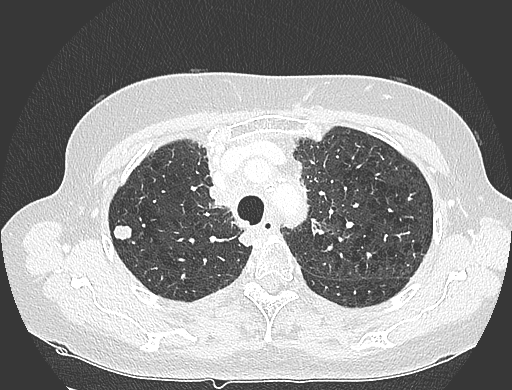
CT of the lungs, contrast-enhanced, seven axial slices from top to bottom, lung window.
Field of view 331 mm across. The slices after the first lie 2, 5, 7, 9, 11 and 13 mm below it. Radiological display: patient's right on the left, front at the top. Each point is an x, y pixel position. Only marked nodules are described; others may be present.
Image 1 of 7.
There are two pulmonary nodules on this slice. (1) Nodule, 1.2 x 1.1 cm, in the right upper lung, abutting the pleura, at (123, 233). (2) Nodule, 1.0 x 0.9 cm, in the upper zone of the right lung, abutting the mediastinal or hilar structures, at (245, 239).
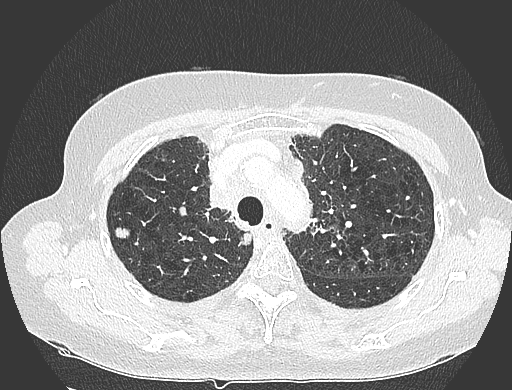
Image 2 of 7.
Three nodules are seen on this slice. (1) Nodule, 1.0 x 0.8 cm, in the upper zone of the right lung, at (123, 233). (2) Nodule, 0.7 x 0.5 cm, in the upper zone of the right lung, at (183, 211). (3) Nodule, 0.9 x 0.8 cm, in the right upper zone, abutting the mediastinal or hilar structures, at (247, 238).
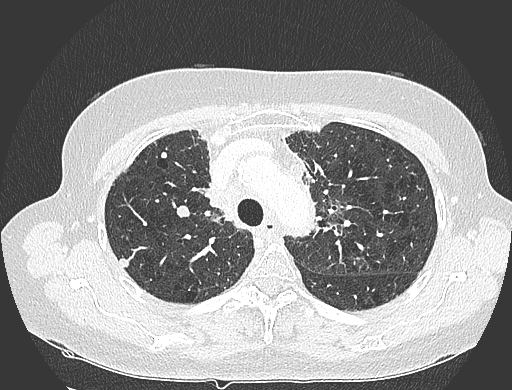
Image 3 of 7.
Three nodules are seen on this slice. (1) Nodule, 0.7 x 0.6 cm, in the upper zone of the right lung, posteriorly, abutting the pleura, at (124, 263). (2) 0.5 x 0.4 cm nodule in the upper zone of the right lung, anterior, close to the pleura, at (164, 155). (3) 0.9 x 0.8 cm nodule in the right upper lung, surrounded by aerated lung, at (183, 212).
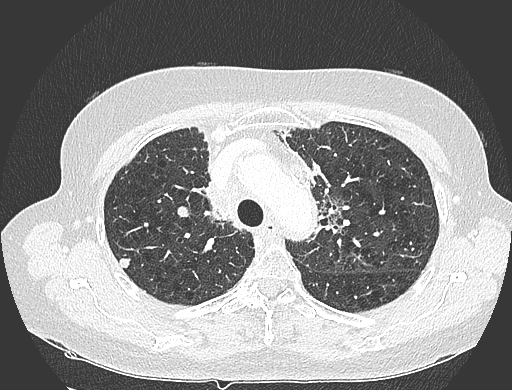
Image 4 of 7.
This slice shows three pulmonary nodules. (1) 0.8 x 0.7 cm nodule in the right upper lung, posterior, in contact with the chest wall pleura, at (125, 262). (2) 0.8 x 0.8 cm nodule in the right upper lung, surrounded by aerated lung, at (183, 211). (3) Nodule, 0.3 x 0.2 cm, in the upper zone of the left lung, at (405, 249).
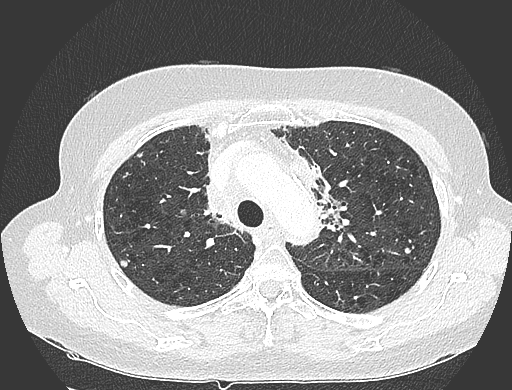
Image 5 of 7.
This slice shows four pulmonary nodules. (1) Nodule, 0.5 x 0.5 cm, in the right upper zone, posterior, at (124, 264). (2) Nodule, 0.3 x 0.3 cm, in the right upper lung, anteriorly, at (139, 156). (3) 0.5 x 0.4 cm nodule in the right upper lung, at (184, 211). (4) 0.5 x 0.4 cm nodule in the left upper lung, at (408, 251).
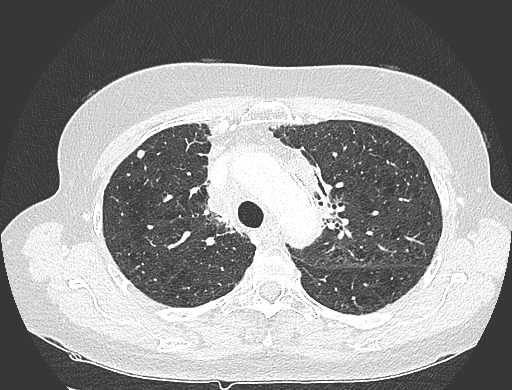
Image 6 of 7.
This slice shows two pulmonary nodules. (1) 0.6 x 0.6 cm nodule in the right upper zone, anterior, at (141, 154). (2) Nodule, 0.3 x 0.2 cm, in the left upper zone, at (407, 251).
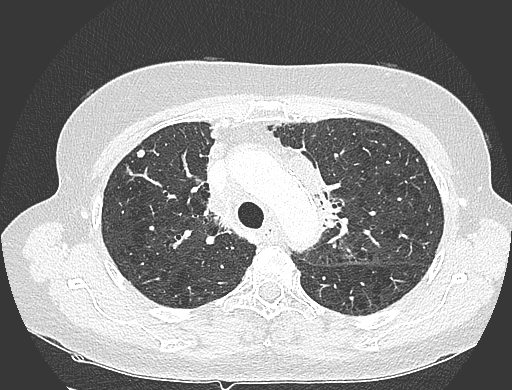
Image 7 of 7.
Two nodules are seen on this slice. (1) Nodule, 0.6 x 0.4 cm, in the right upper zone, anteriorly, at (141, 154). (2) Nodule, 0.5 x 0.5 cm, in the right upper lung, anterior, at (214, 134).
Conclusion: Multiple pulmonary nodules in both lungs.